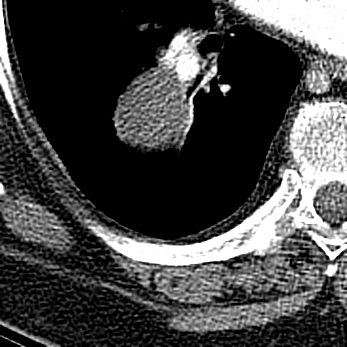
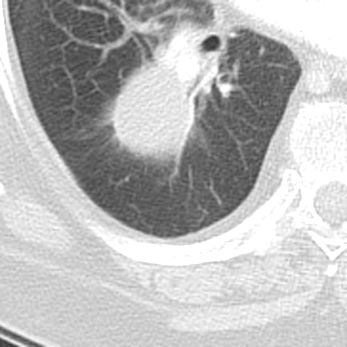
CT of the lungs, targeted axial image, mediastinal window, then lung window.
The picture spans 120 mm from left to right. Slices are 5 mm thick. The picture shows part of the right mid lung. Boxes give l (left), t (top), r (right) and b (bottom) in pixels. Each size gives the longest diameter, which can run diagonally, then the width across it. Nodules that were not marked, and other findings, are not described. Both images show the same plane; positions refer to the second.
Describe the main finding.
This slice shows a solid mass of about 35 by 29 mm in the right mid lung, abutting the mediastinal or hilar structures.
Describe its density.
On the soft-tissue window it remains visible, about 20 HU.
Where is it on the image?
Position: l=116, t=63, r=192, b=161.